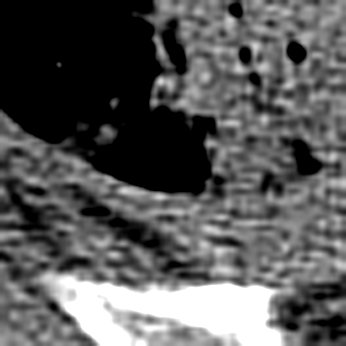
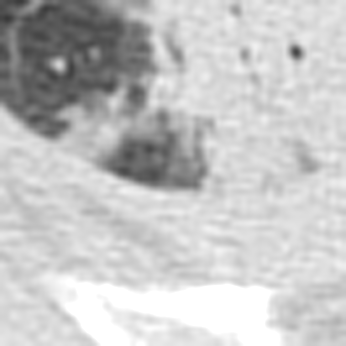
Chest CT, enlarged transverse slice, shown in a soft-tissue window and a lung window.
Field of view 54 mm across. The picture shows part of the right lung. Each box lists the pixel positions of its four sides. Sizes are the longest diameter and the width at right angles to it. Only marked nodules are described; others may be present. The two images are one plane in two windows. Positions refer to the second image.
Description: A lesion is seen in the right lung; it measures about 1.1 x 0.8 cm on this slice. It lies within left=63, top=115, right=130, bottom=162.
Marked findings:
1.1 cm lesion in the right lung.